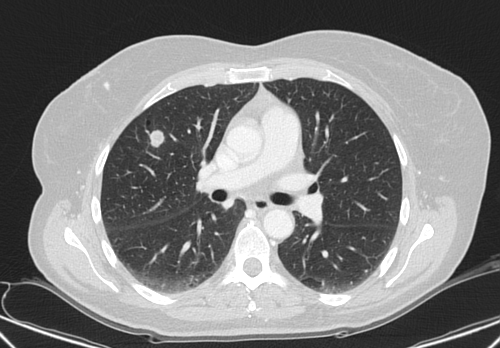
Chest CT with intravenous contrast, axial slice at the level of the middle lung zones, lung window settings.
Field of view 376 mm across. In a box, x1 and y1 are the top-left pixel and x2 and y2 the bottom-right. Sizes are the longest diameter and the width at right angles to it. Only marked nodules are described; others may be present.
On this image: Solid nodule in the right mid lung, anteriorly, away from the chest wall, about 13 by 12 mm. It is of uniform soft-tissue density and hides the vessels within it. Location on the image: x1=150 y1=131 x2=164 y2=147.
Summary: Solid nodule in the mid zone of the right lung, 13 mm.